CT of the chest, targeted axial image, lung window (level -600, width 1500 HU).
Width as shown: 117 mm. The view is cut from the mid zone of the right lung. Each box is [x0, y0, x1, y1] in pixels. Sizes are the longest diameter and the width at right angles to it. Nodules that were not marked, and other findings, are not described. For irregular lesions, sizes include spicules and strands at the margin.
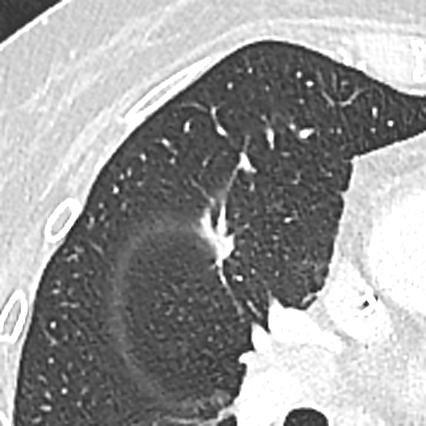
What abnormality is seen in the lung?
There is a lobulated or irregular solid pulmonary nodule in the right mid lung, surrounded by aerated lung, measuring about 17 by 8 mm.
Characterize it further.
It is of uniform soft-tissue density and hides the vessels within it.
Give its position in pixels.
Its bounding box is [203, 209, 234, 269].